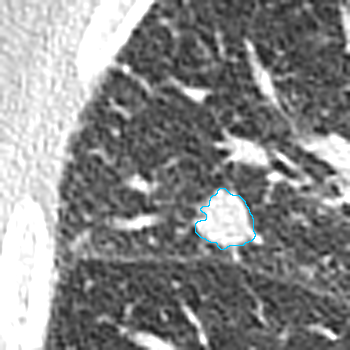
CT of the lungs, enlarged transverse slice, lung window (level -550, width 1400 HU).
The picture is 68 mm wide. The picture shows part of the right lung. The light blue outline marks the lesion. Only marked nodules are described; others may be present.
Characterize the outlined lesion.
A solid nodule is seen in the right lung, surrounded by aerated lung; it measures about 11 by 11 mm on this slice.
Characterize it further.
It is dense throughout, with no ground-glass part.